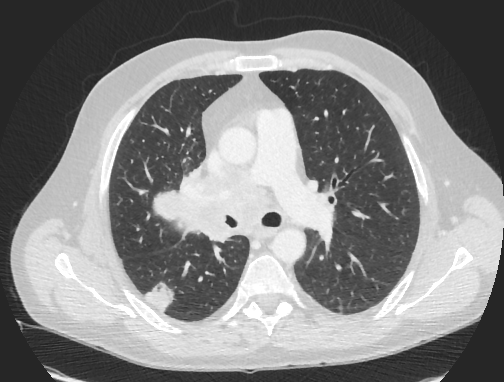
Chest CT with intravenous contrast, transverse slice, lung window (level -500, width 1500 HU).
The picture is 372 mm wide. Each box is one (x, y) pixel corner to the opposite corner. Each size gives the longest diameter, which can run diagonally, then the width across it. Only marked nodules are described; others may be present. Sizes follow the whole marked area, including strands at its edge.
FINDINGS: There is a lobulated or irregular solid nodule in the right lung, posteriorly, against the costal pleura, measuring about 2.0 x 1.8 cm. It is dense throughout, with no ground-glass part. Location on the image: (145, 285) to (169, 312).
Summary: 2.0 cm solid nodule in the right lung.